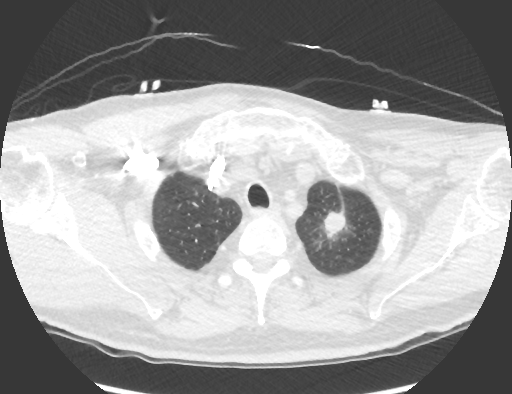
Chest CT with intravenous contrast, transverse slice, lung window (level -600, width 1500 HU).
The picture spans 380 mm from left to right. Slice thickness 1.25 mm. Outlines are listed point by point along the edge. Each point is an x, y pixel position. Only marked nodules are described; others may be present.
{"findings": "This slice shows a solid mass of about 22 x 16 mm in the left upper lobe.", "position": "Its outline runs through 341,212 337,213 331,211 324,220 325,234 328,238 330,238 342,230 345,224 345,218."}